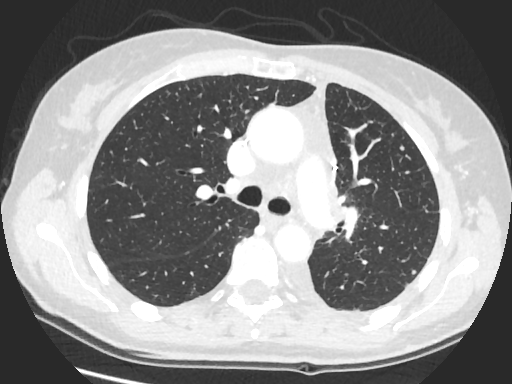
Thoracic CT with intravenous contrast, series of six axial images, cranial to caudal, lung window settings.
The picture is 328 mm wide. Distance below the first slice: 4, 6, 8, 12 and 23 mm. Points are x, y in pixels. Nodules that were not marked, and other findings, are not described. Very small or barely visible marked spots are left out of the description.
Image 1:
There are two pulmonary nodules on this slice. (1) 3 mm lung nodule in the left lung, peripheral, at (403, 148). (2) Lung nodule, 4 mm, in the left lung, posteriorly, against the costal pleura, at (414, 272).
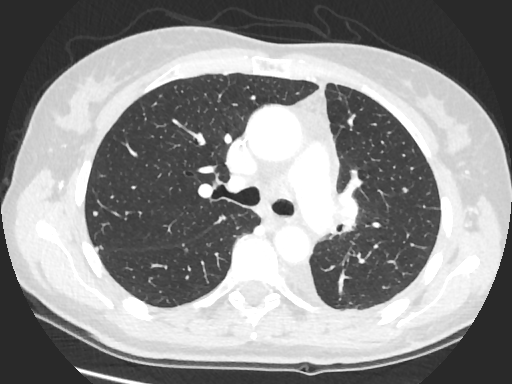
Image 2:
Four nodules are seen on this slice. (1) Lung nodule, 4 mm, in the mid zone of the right lung, peripheral, at (96, 214). (2) Lung nodule, 4 mm, in the right mid lung, posterior, abutting the pleura, at (96, 249). (3) Lung nodule, 3 mm, in the right mid lung, posterior, in contact with the chest wall pleura, at (101, 246). (4) Lung nodule, 3 mm, in the mid zone of the right lung, posterior, at (187, 250).
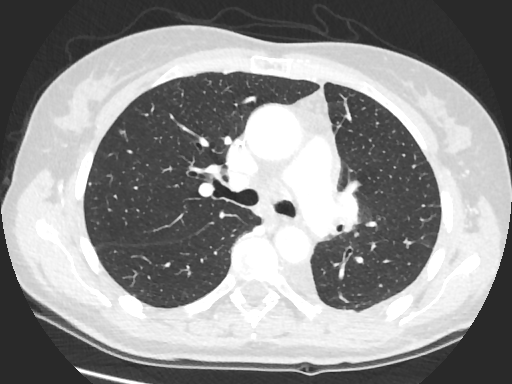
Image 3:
Lung nodule in the mid zone of the right lung, anteriorly, peripheral, about 3 mm. It lies about 6 mm from the chest wall pleura. Location on the image: (121, 132).
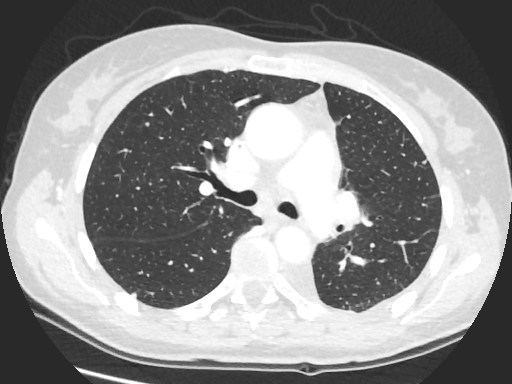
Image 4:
A lung nodule is seen in the right mid lung, anterior, away from the chest wall; it measures about 3 mm on this slice. Position: (147, 124).
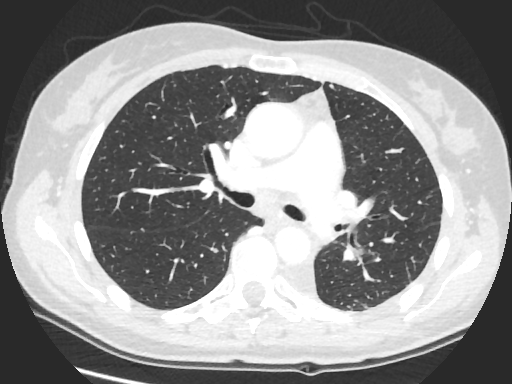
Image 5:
There is a lung nodule in the right mid lung, posteriorly, measuring about 3 mm. It lies at (215, 250).
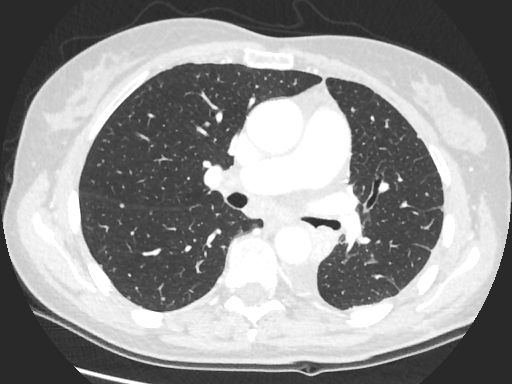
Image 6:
There are two pulmonary nodules on this slice. (1) Lung nodule, 3 mm, in the mid zone of the right lung, surrounded by aerated lung, at (122, 206). (2) 4 mm lung nodule in the right mid zone, anteriorly, at (207, 124).
Summary: These slices show multiple nodules in both lungs.